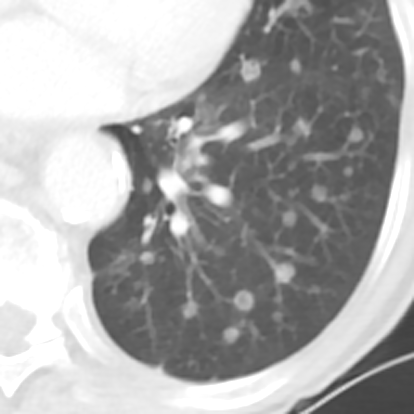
CT of the lungs, axial image, magnified, lung window settings.
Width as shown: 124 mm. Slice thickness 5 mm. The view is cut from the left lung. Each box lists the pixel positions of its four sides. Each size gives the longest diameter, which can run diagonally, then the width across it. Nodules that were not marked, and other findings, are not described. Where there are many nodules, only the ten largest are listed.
FINDINGS: Numerous pulmonary nodules are seen on this slice. (1) 0.5 x 0.4 cm pulmonary nodule in the left lung, surrounded by aerated lung, within left=183, top=301, right=198, bottom=315. (2) Pulmonary nodule, 0.6 x 0.5 cm, in the left lung, peripheral, within left=221, top=325, right=242, bottom=341. (3) 0.7 x 0.6 cm pulmonary nodule in the left lung, away from the chest wall, within left=236, top=293, right=258, bottom=313. (4) 0.8 x 0.7 cm pulmonary nodule in the left lung, within left=241, top=61, right=259, bottom=83. (5) 0.8 x 0.5 cm cluster of touching nodules or irregular nodule in the left lung, close to the pleura, within left=270, top=297, right=283, bottom=322. (6) 0.8 x 0.5 cm pulmonary nodule in the left lung, away from the chest wall, within left=277, top=264, right=296, bottom=286. (7) 0.6 x 0.4 cm pulmonary nodule in the left lung, surrounded by aerated lung, within left=282, top=212, right=294, bottom=232. (8) Pulmonary nodule, 0.7 x 0.6 cm, in the left lung, away from the chest wall, within left=293, top=115, right=313, bottom=136. (9) 0.5 x 0.5 cm pulmonary nodule in the left lung, away from the chest wall, within left=314, top=186, right=328, bottom=203. (10) 0.5 x 0.4 cm pulmonary nodule in the left lung, within left=349, top=128, right=363, bottom=144.
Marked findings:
Multiple pulmonary nodules, up to 0.8 cm here.